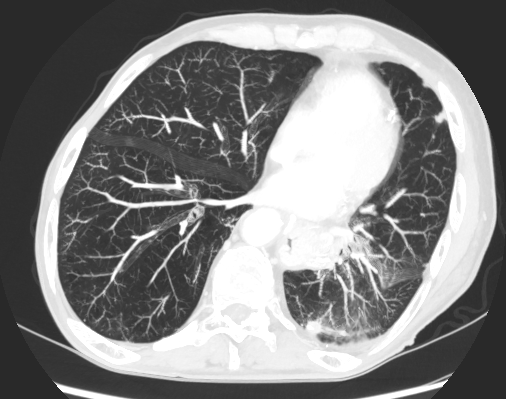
CT of the chest, contrast-enhanced, 9 mm axial MIP, lung window.
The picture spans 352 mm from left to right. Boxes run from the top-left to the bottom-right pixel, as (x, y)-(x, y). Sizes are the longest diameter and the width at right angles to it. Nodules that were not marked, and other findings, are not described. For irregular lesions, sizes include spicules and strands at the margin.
Findings: At least two lesions are seen on this projection. (1) Group of merging nodules or irregular mass, 34 x 21 mm, in the left lung, posteriorly, within (304, 311)-(350, 337). (2) Nodule, 12 x 10 mm, in the left lung, anterior, within (435, 109)-(447, 124).
Summary: Multiple pulmonary lesions in the left lung, up to 34 mm here.